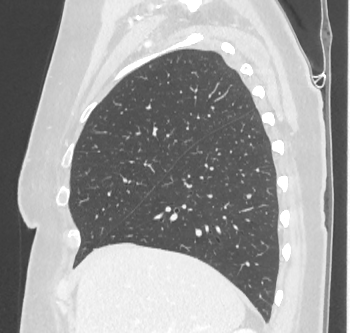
CT of the chest, sagittal reconstruction, lung window settings.
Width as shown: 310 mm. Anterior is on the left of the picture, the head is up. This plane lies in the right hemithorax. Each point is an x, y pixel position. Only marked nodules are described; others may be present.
This plane shows a pulmonary nodule of about 0.5 x 0.5 cm in the right lung, posteriorly. Position: (249, 195).